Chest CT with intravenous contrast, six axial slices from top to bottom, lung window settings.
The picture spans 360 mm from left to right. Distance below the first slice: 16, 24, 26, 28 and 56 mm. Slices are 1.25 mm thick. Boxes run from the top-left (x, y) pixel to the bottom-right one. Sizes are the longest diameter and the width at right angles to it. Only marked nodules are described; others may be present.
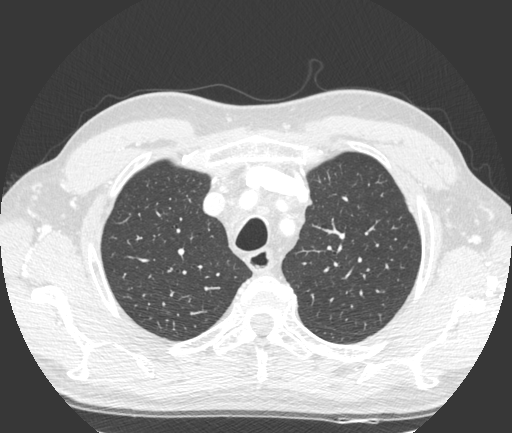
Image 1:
No marked nodule on this slice.
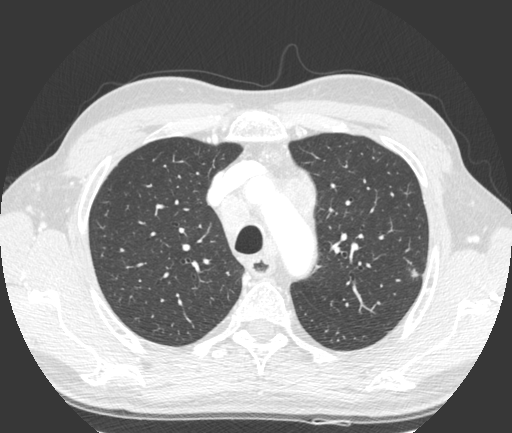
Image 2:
There is a solid nodule in the left upper lobe, measuring about 0.6 x 0.5 cm. It is larger on the slices below. Location on the image: (411, 270) to (418, 277).
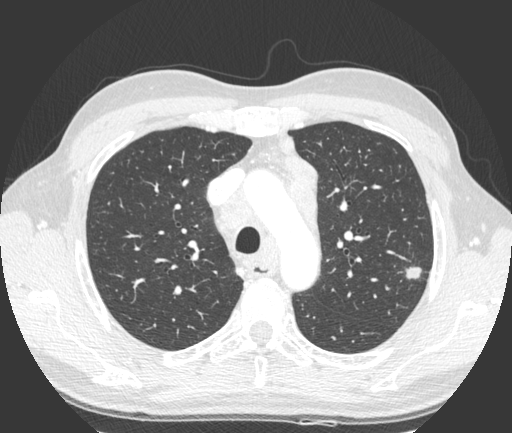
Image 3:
The nodule measures about 1.2 x 0.9 cm here. It lies within (407, 268) to (421, 278).
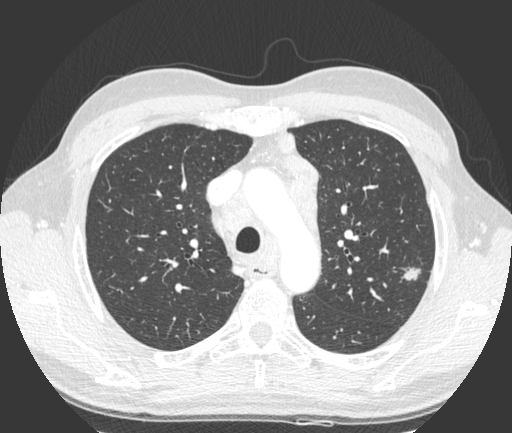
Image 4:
The nodule measures about 1.2 x 0.8 cm here. Its bounding box is (404, 269) to (419, 280).
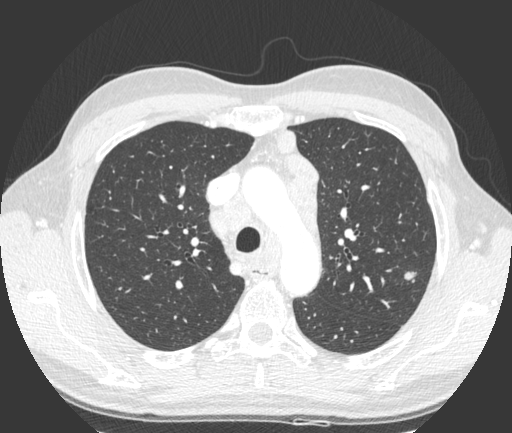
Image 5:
At this level it is about 1.0 x 0.6 cm. It is larger on the slices above. Position: (405, 272) to (417, 280).
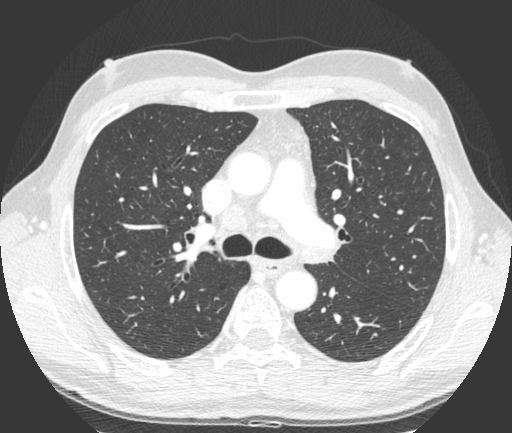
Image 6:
No marked nodule on this slice.
Conclusion: Solid nodule in the left upper lobe, up to 1.2 cm on these images.